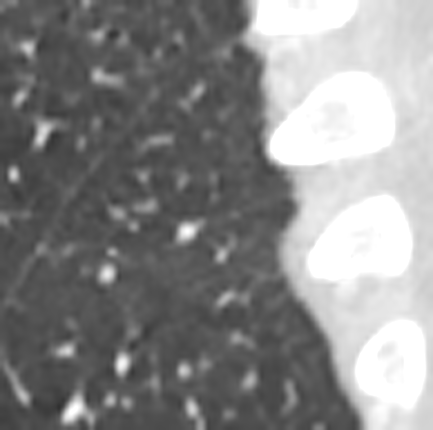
Thoracic CT, enlarged sagittal reconstruction, lung window.
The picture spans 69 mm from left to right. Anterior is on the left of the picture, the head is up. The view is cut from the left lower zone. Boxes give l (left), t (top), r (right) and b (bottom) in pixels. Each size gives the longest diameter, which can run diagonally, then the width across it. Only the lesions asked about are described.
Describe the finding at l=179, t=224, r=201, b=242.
Pulmonary nodule in the left lower zone, about 4 mm.